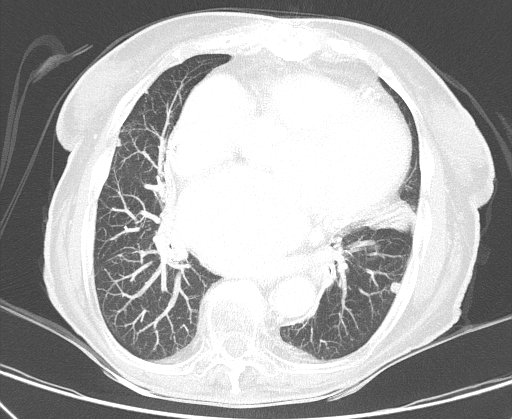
CT of the lungs, contrast-enhanced, 11 mm axial MIP, lung window.
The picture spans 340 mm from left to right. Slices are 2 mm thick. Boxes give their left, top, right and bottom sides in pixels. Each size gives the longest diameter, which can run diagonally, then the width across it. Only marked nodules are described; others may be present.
FINDINGS: A solid nodule is seen in the left lung, posteriorly; it measures about 9 x 7 mm on this projection. Position: left=390, top=282, right=400, bottom=294.
Conclusion: Left lung: solid nodule, 8 mm in average diameter.